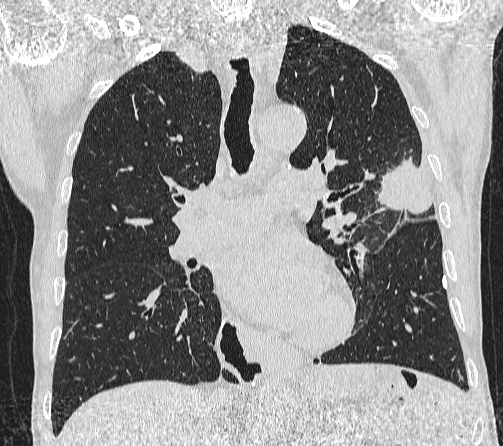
CT of the lungs, coronal reconstruction, lung window.
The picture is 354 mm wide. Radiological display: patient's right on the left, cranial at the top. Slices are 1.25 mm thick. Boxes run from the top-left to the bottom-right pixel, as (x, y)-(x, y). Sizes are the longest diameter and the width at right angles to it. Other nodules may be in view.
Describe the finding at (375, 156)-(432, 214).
Solid mass in the left lung, about 4.2 x 4.0 cm. It is dense throughout, with no ground-glass part.